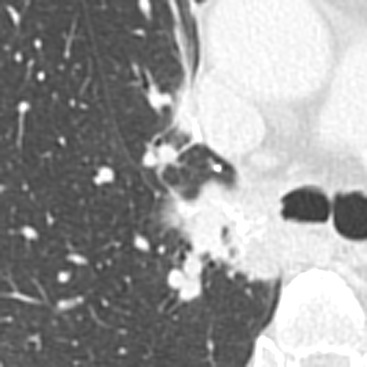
CT of the chest, six magnified axial slices from top to bottom, lung window settings.
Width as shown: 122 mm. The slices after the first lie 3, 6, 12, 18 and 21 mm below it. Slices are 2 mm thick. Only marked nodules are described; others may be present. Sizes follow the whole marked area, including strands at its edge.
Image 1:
There is a solid mass in the lung, measuring about 2.0 x 1.5 cm. It is larger on the slices below.
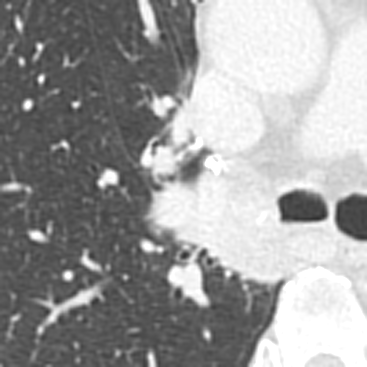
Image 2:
About 2.9 x 1.7 cm here.
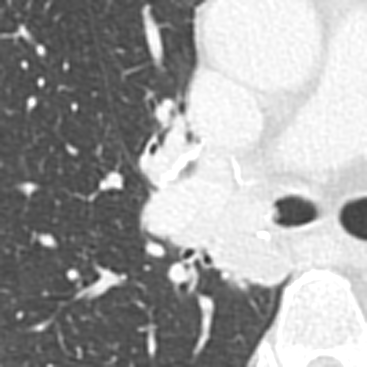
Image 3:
The mass measures about 3.1 x 2.1 cm here.
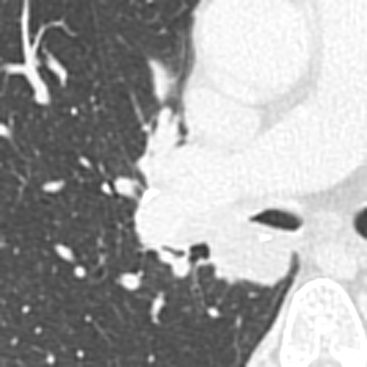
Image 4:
About 2.8 x 1.9 cm here. It is dense throughout, with no ground-glass part.
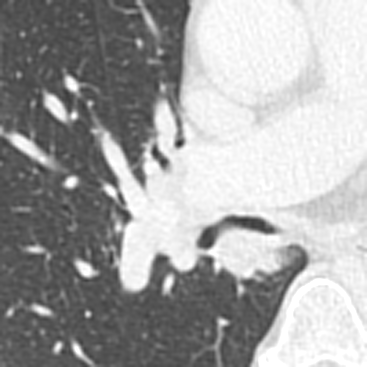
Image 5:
The mass measures about 2.3 x 1.6 cm here.
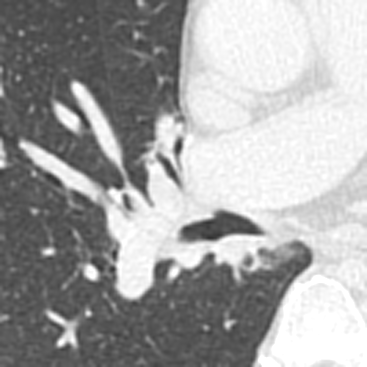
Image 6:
It measures about 2.2 x 1.1 cm on this slice. It is larger on the slices above.
Summary: Solid mass in the lung, up to 3.1 cm on these images.